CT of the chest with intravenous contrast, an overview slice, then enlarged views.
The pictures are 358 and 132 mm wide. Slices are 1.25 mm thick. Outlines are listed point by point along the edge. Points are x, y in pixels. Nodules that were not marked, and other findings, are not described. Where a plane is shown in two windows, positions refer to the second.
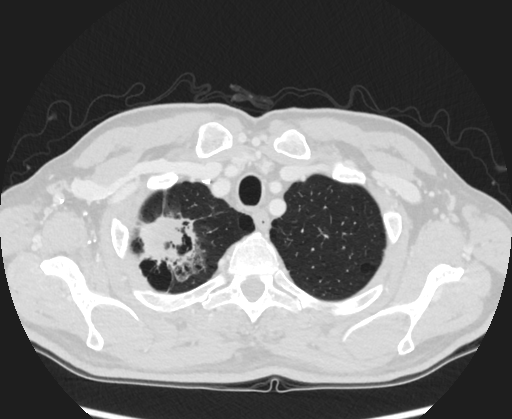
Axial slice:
A cavitating mass is seen in the right upper lobe, abutting the pleura; it measures about 42 by 36 mm on this slice. Its edge follows (142, 226) (140, 237) (146, 255) (152, 256) (158, 261) (165, 262) (170, 266) (183, 264) (194, 255) (197, 243) (190, 219) (158, 217).
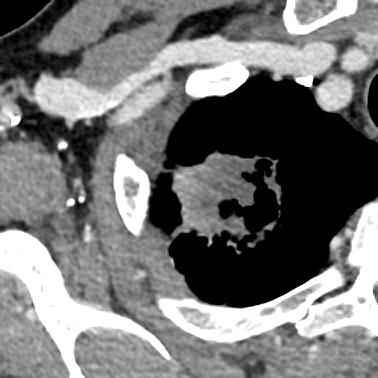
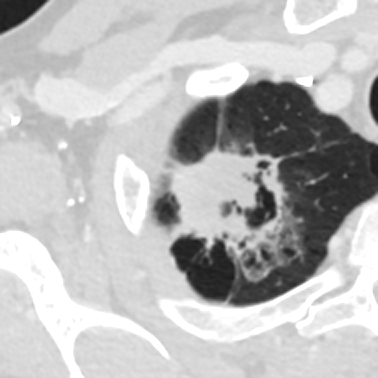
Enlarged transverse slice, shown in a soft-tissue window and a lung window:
Cavitating mass in the lung, abutting the pleura, about 42 by 36 mm. There is cavitation within it. Its outline runs through (176, 171) (172, 192) (185, 229) (233, 251) (246, 251) (258, 247) (281, 228) (287, 205) (277, 174) (277, 161) (272, 156) (209, 152).
IMPRESSION: Cavitating mass in the right upper lobe, up to 42 mm on these images.